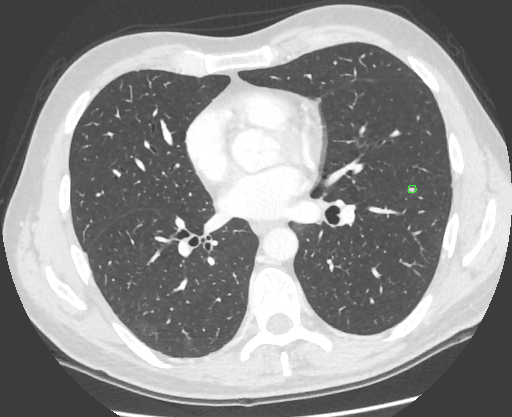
CT of the chest, contrast-enhanced, axial image, lung window (level -600, width 1600 HU).
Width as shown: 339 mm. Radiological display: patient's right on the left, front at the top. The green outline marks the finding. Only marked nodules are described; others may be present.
A nodule is seen in the mid zone of the left lung, away from the chest wall; it measures about 5 mm on this slice.